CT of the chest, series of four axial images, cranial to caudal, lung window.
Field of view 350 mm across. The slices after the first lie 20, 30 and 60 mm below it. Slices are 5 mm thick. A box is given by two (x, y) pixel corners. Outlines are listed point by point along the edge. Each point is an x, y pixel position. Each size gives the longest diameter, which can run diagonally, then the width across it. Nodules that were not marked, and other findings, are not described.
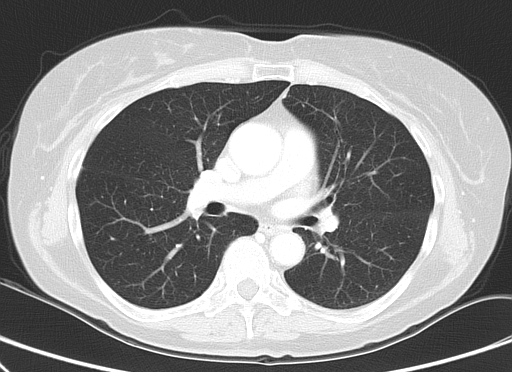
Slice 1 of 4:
No nodule is marked on this slice.
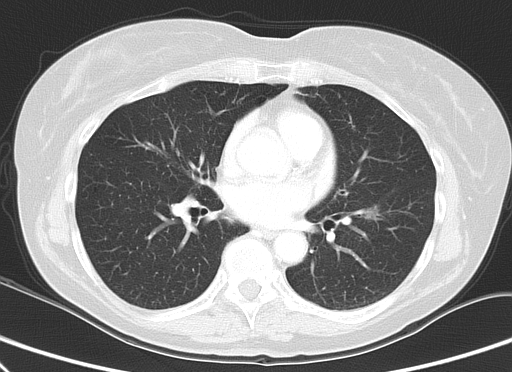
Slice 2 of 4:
This slice shows a lung nodule of about 12 by 10 mm in the left lung, away from the chest wall. Outline: (376, 205) (370, 206) (365, 209) (366, 219) (376, 219) (379, 213) (379, 209).
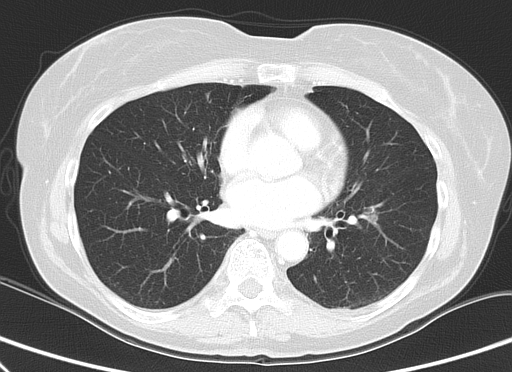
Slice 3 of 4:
The lung nodule measures about 8 mm here. Its bounding box is (367, 212)-(377, 222).
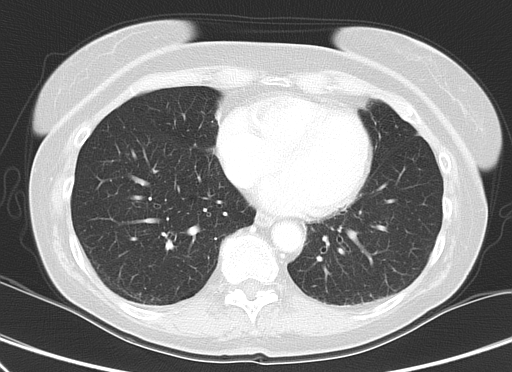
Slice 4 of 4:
No nodule is recorded at this level.
Conclusion: Lung nodule in the left lung, up to 12 mm on these images.